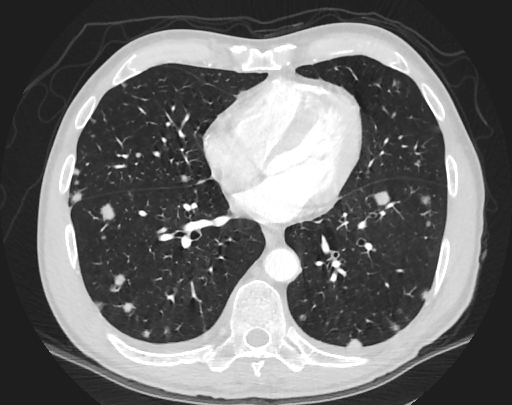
Chest CT, transverse slice through the lower lungs, lung window settings.
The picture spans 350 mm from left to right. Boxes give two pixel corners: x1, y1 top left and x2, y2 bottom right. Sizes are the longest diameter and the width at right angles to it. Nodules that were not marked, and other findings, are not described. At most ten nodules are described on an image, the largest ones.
FINDINGS: This slice shows many nodules. (1) Pulmonary nodule, 1.0 x 0.6 cm, in the lower zone of the right lung, within x1=71 y1=192 x2=81 y2=203. (2) 1.2 x 1.0 cm pulmonary nodule in the lower zone of the right lung, within x1=101 y1=203 x2=115 y2=220. (3) Pulmonary nodule, 0.8 x 0.8 cm, in the right lower zone, posterior, within x1=115 y1=275 x2=125 y2=285. (4) 0.8 x 0.6 cm pulmonary nodule in the right lower lung, posteriorly, within x1=124 y1=303 x2=133 y2=313. (5) 0.6 x 0.5 cm pulmonary nodule in the right lower zone, posterior, peripheral, within x1=144 y1=330 x2=150 y2=337. (6) 0.6 x 0.5 cm pulmonary nodule in the lower zone of the right lung, within x1=181 y1=175 x2=190 y2=182. (7) 1.1 x 0.7 cm pulmonary nodule in the lower zone of the left lung, posteriorly, abutting the pleura, within x1=346 y1=339 x2=361 y2=347. (8) Pulmonary nodule, 1.2 x 1.1 cm, in the lower zone of the left lung, surrounded by aerated lung, within x1=375 y1=191 x2=389 y2=205. (9) 0.6 x 0.5 cm pulmonary nodule in the left lower zone, posteriorly, abutting the pleura, within x1=392 y1=324 x2=400 y2=331. (10) 0.7 x 0.6 cm pulmonary nodule in the lower zone of the left lung, within x1=422 y1=195 x2=430 y2=205.
Summary: Multiple pulmonary nodules in both lungs, up to 1.2 cm here.